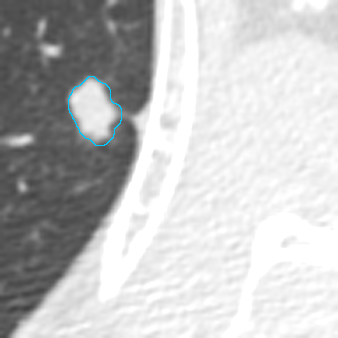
Chest CT, enlarged axial image, lung window.
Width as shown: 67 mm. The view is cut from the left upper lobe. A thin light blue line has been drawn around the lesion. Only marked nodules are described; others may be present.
{"findings": "There is a solid nodule in the left upper lobe, measuring about 13 by 10 mm.", "appearance": "It is of uniform soft-tissue density and hides the vessels within it."}